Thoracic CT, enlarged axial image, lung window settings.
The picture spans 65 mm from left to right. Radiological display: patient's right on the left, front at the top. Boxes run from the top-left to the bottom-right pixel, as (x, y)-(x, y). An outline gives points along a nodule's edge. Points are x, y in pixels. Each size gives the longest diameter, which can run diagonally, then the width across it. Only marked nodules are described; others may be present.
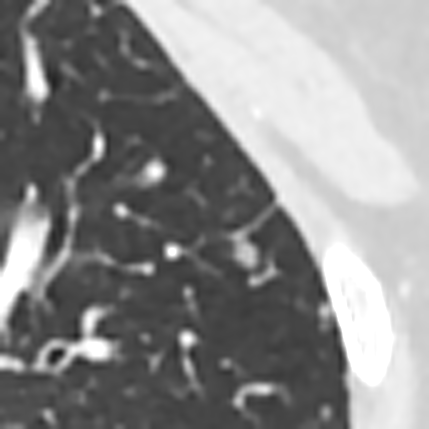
{"findings": "Two nodules are seen on this slice. (1) 6 x 4 mm nodule, outline (237, 240) (236, 263) (247, 273) (258, 272) (262, 250) (251, 240). (2) Nodule, 3 mm, within (319, 305)-(338, 323).", "impression": "Multiple pulmonary nodules, up to 6 mm here."}